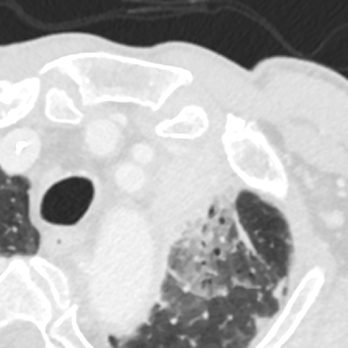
Chest CT, four magnified axial slices from top to bottom, lung window (level -500, width 1500 HU).
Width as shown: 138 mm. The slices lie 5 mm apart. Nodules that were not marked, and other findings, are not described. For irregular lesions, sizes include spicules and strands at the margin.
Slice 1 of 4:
There is a solid mass in the lung, measuring about 39 by 24 mm. This slice passes near its upper edge.
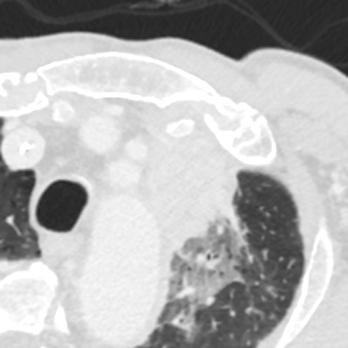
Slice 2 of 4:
About 46 by 34 mm here.
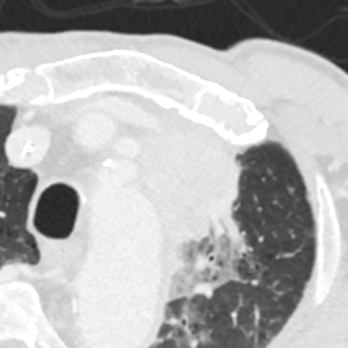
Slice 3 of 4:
At this level it is about 58 by 37 mm. It is dense throughout, with no ground-glass part.
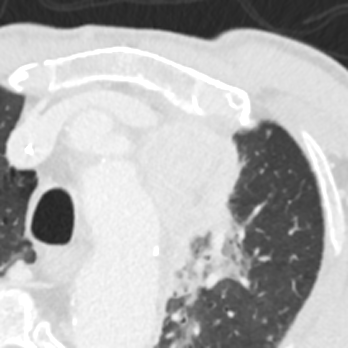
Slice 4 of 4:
About 59 by 39 mm here.
Conclusion: Solid mass in the lung, up to 59 mm on these images.